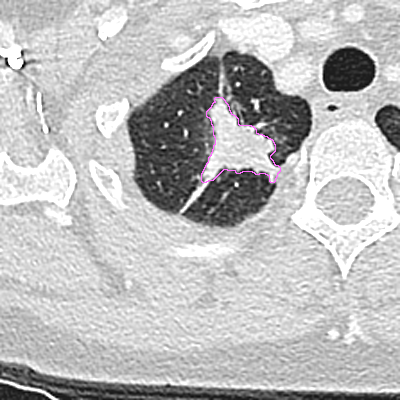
CT of the chest, enlarged transverse slice, lung window settings.
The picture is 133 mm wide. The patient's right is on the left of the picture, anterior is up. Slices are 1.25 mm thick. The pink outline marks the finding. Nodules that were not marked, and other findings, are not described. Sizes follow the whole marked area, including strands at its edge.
Irregular solid nodule in the lung, about 33 by 26 mm. It is of uniform soft-tissue density and hides the vessels within it.